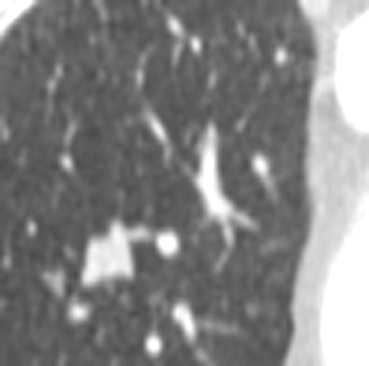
Chest CT, enlarged coronal reconstruction, lung window (level -600, width 1600 HU).
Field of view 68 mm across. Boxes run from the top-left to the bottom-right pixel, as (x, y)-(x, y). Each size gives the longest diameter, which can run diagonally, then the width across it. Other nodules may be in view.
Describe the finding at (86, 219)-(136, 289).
Solid nodule, about 1.4 x 1.0 cm.